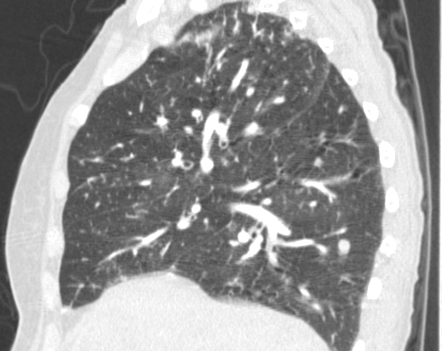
Thoracic CT, sagittal reformat, lung window (level -600, width 1500 HU).
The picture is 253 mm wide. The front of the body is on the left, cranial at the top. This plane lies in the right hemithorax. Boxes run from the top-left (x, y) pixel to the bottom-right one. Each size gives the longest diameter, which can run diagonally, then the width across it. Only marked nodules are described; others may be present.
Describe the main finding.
Solid nodule in the right lung, posterior, about 1.0 x 0.8 cm.
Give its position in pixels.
Position: (338, 238) to (350, 255).